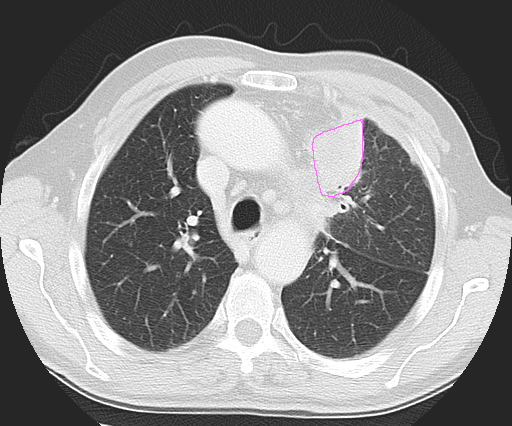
CT of the lungs, contrast-enhanced, axial image through the upper lungs, lung window.
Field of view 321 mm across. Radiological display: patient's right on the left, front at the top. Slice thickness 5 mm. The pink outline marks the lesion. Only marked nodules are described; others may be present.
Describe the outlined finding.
A solid mass is seen in the left upper lobe, anterior; it measures about 52 x 34 mm on this slice.